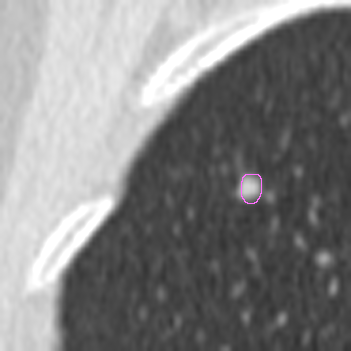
CT of the lungs, targeted sagittal reconstruction, lung window (level -500, width 1500 HU).
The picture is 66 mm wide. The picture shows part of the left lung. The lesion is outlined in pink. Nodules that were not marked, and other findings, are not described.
- Findings: Lung nodule in the left lung, about 5 mm.
- Impression: Lung nodule in the left lung, mean diameter 4 mm.